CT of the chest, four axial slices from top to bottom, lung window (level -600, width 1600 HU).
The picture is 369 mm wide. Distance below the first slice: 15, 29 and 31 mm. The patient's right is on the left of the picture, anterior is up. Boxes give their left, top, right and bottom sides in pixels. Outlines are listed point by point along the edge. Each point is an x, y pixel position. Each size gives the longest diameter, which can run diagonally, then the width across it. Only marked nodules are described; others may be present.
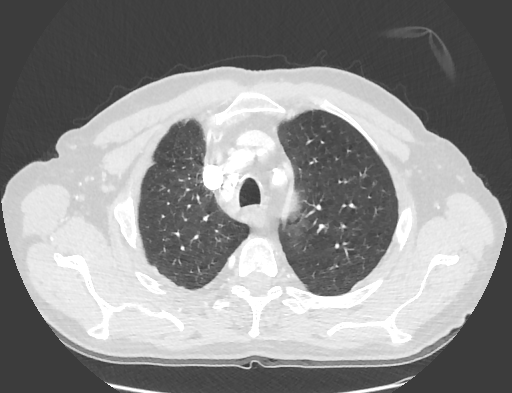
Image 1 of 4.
No nodule is recorded at this level.
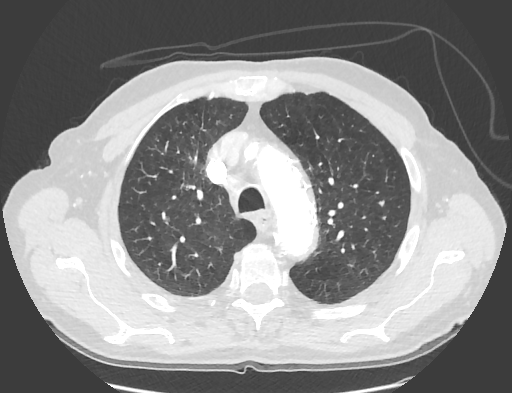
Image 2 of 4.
No nodule is recorded at this level.
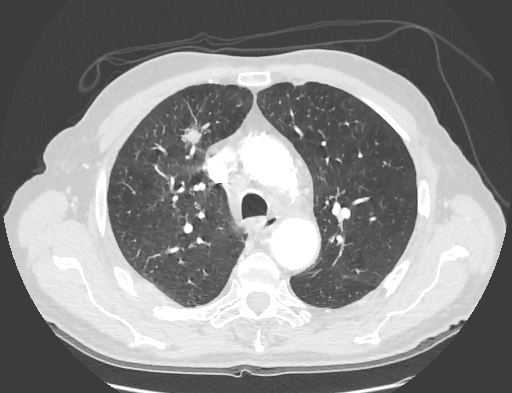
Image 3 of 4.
This slice shows a solid pulmonary nodule of about 1.0 x 0.9 cm in the right upper lobe, anterior. It lies within left=188, top=132, right=201, bottom=143.
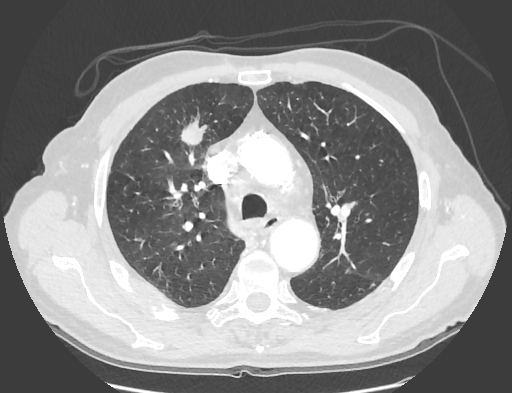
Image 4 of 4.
This slice shows a solid pulmonary nodule of about 2.0 x 1.5 cm in the right upper lobe, anterior. Its outline runs through (195, 119) (189, 125) (184, 127) (182, 133) (182, 139) (188, 144) (193, 146) (201, 144) (201, 128).
Summary: Solid pulmonary nodule in the right upper lobe, up to 2.0 cm on these images.